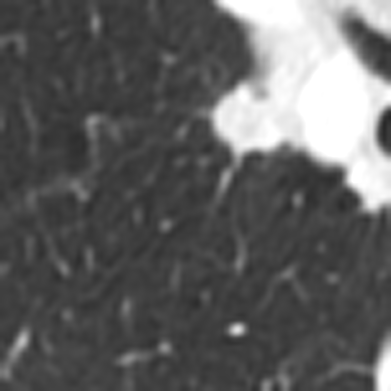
Chest CT, targeted axial slice, lung window.
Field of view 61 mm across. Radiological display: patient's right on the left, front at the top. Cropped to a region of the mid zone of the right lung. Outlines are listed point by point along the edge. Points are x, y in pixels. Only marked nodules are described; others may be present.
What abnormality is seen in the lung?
There is a solid nodule in the right mid lung, against the mediastinum or hilum, measuring about 12 by 10 mm.
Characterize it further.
It is dense throughout, with no ground-glass part.
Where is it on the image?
Its edge follows 239,88 217,109 218,133 239,153 279,148 282,127 271,95.